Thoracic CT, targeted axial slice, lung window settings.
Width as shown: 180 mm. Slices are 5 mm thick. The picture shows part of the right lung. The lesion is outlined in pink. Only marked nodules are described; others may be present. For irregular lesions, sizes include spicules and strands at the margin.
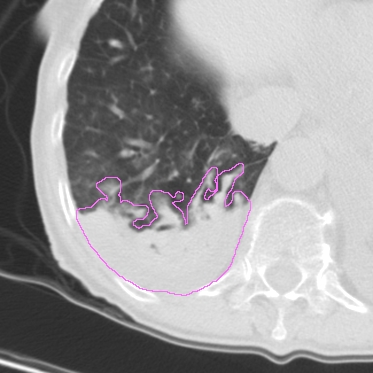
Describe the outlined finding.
This slice shows an irregular mass or group of merging nodules of about 8.3 x 6.5 cm in the right lung.
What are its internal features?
It is dense throughout, with no ground-glass part.